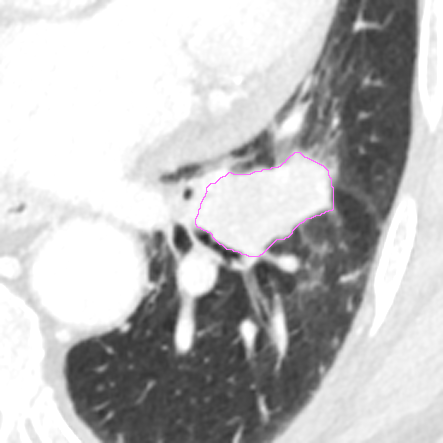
Chest CT, magnified transverse slice, lung window settings.
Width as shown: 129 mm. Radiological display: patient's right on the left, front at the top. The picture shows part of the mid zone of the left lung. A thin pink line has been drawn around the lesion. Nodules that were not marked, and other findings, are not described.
Description: This slice shows a solid mass of about 41 by 25 mm in the mid zone of the left lung.